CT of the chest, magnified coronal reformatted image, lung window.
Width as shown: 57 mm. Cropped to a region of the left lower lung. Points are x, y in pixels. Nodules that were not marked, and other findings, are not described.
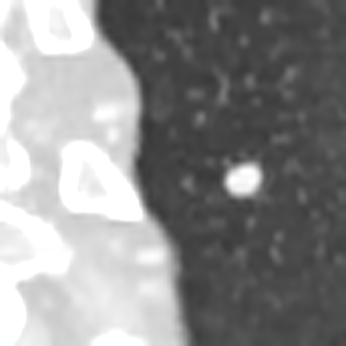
On this image: Nodule in the left lower zone, about 0.6 x 0.5 cm. Position: (245, 183).
IMPRESSION: Left lower lung: nodule, 0.6 cm.